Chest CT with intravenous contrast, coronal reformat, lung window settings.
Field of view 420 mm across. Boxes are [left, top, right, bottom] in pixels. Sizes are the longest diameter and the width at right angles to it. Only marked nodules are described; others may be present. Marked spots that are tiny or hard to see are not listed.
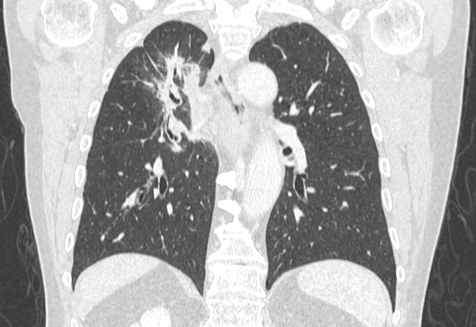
A solid nodule is seen in the right upper lobe; it measures about 19 by 16 mm on this plane. Position: [184, 75, 200, 93].